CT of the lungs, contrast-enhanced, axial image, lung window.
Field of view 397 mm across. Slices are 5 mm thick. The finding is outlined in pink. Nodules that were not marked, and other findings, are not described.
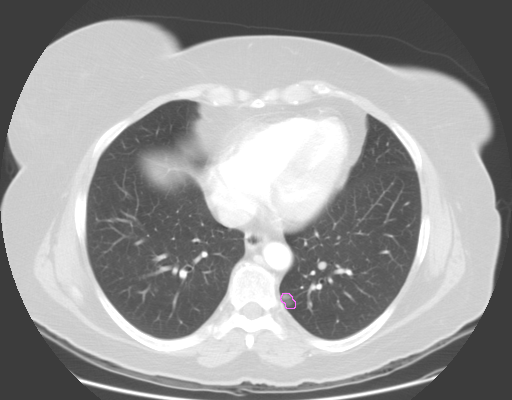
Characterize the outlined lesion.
Pulmonary nodule in the left lower lung, posteriorly, about 13 by 8 mm.